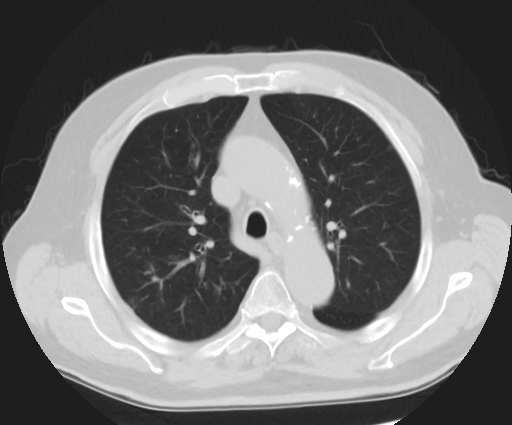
CT of the lungs, series of five axial images, cranial to caudal, lung window settings.
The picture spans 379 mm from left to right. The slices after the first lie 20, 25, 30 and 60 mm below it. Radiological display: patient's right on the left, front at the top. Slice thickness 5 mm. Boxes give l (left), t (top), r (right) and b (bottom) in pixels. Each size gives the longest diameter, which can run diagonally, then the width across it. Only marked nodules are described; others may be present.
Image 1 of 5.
No nodule is recorded at this level.
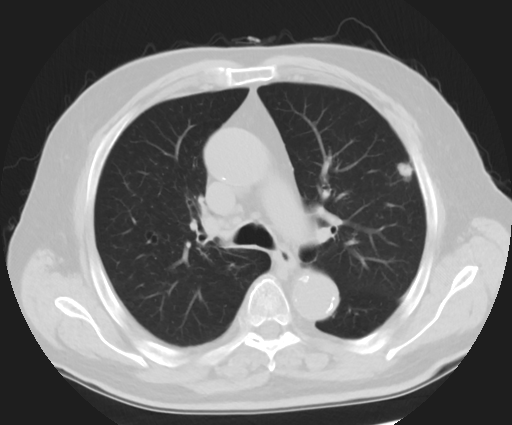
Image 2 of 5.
There is a nodule in the left lung, close to the pleura, measuring about 1.2 x 1.0 cm. Its bounding box is l=398, t=163, r=413, b=176.
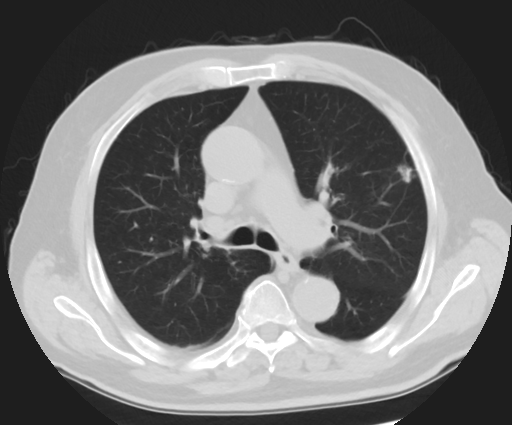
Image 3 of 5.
It measures about 0.8 x 0.7 cm on this slice. Its bounding box is l=401, t=167, r=409, b=177.
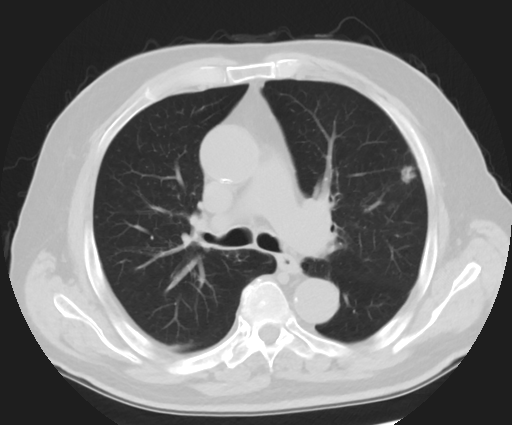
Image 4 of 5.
It measures about 1.4 x 1.2 cm on this slice. This is its widest level. Distance to the pleura is about 2 mm. Position: l=401, t=166, r=416, b=184.
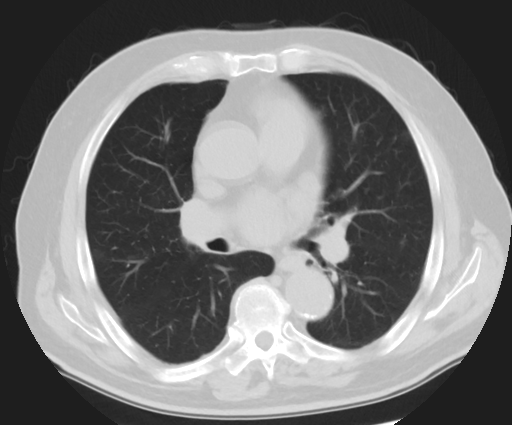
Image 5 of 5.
No nodule is marked on this slice.
Impression: Nodule in the left lung, up to 1.4 cm on these images.